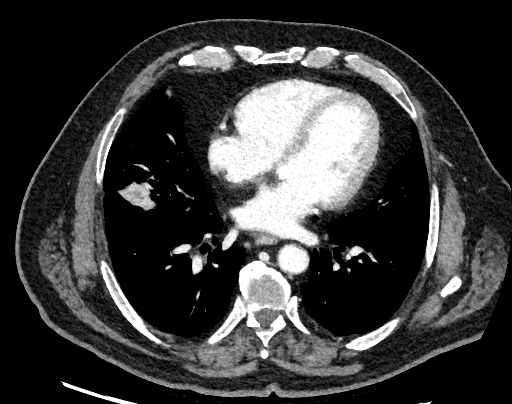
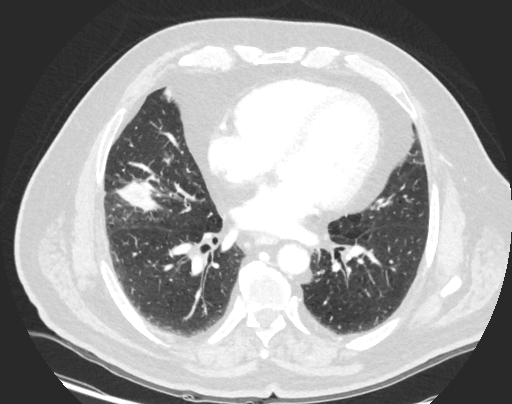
CT of the lungs, axial slice, mediastinal window, then lung window.
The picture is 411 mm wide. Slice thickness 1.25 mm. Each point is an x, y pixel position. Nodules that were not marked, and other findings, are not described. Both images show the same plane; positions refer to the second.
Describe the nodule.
Solid lung mass in the right lung, close to the pleura, about 36 by 21 mm.
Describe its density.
On the soft-tissue window it remains visible, about 110 HU. It lies about 9 mm from the chest wall pleura.
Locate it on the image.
It lies at (135, 194).